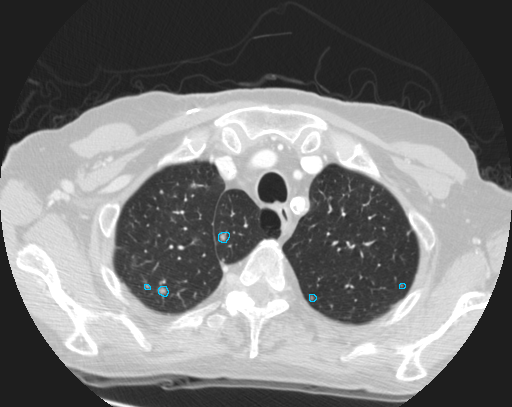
Chest CT with intravenous contrast, transverse slice, lung window settings.
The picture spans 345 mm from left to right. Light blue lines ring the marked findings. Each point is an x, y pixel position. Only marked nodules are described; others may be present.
Findings: Five nodules are seen on this slice. (1) 0.4 x 0.2 cm nodule in the upper zone of the right lung, posteriorly, subpleural, at (146, 286). (2) Nodule, 0.6 x 0.5 cm, in the right upper zone, posterior, close to the pleura, at (162, 290). (3) Nodule, 0.7 x 0.6 cm, in the upper zone of the right lung, away from the chest wall, at (223, 237). (4) Nodule, 0.4 x 0.4 cm, in the left upper zone, posteriorly, at (312, 297). (5) Nodule, 0.3 x 0.3 cm, in the left upper zone, posterior, subpleural, at (402, 285).
Impression: Five pulmonary nodules in both lungs, the largest 0.7 cm on this slice.